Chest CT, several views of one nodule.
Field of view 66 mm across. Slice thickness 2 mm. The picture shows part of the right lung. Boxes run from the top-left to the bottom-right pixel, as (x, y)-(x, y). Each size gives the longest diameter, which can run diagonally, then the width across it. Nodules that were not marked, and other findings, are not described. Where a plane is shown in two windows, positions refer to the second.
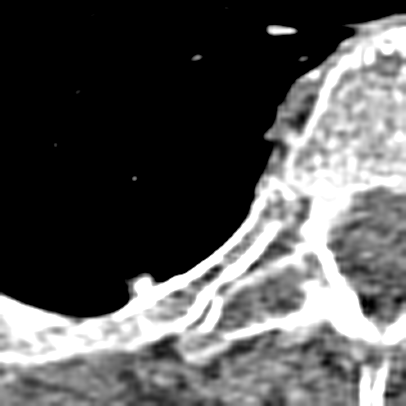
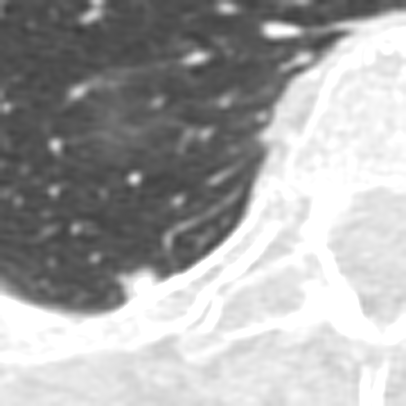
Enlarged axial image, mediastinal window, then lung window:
Solid nodule in the right lung, in contact with the chest wall pleura, about 6 mm. Location on the image: (122, 266)-(161, 301).
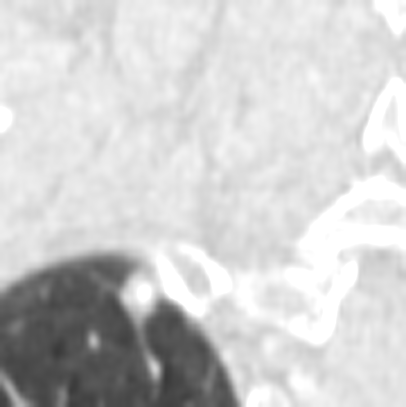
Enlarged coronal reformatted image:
This plane shows a solid nodule of about 8 by 6 mm in the right lung. Its bounding box is (122, 271)-(161, 313).
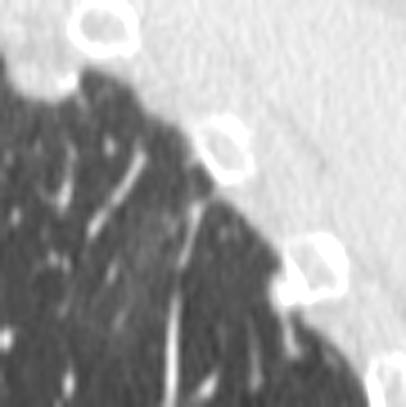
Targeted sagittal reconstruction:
This plane shows an oval solid nodule of about 8 by 5 mm in the right lung. It lies within (267, 271)-(295, 313).
Conclusion: Solid nodule in the right lung. It has a volume of about 130 mm³ and a craniocaudal extent of 7 mm.